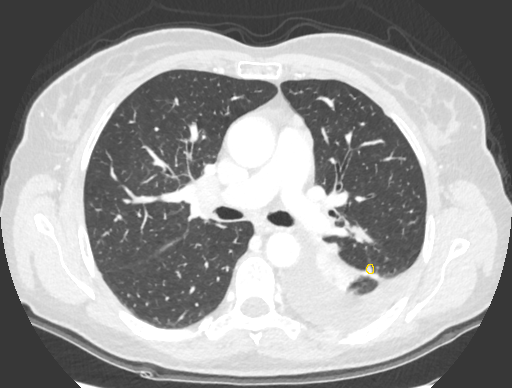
CT of the chest, axial slice, lung window.
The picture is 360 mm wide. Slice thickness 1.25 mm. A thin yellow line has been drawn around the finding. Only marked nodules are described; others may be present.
Description: There is a nodule in the left lung, posterior, measuring about 5 mm.
Conclusion: Nodule in the left lung, mean diameter 5 mm.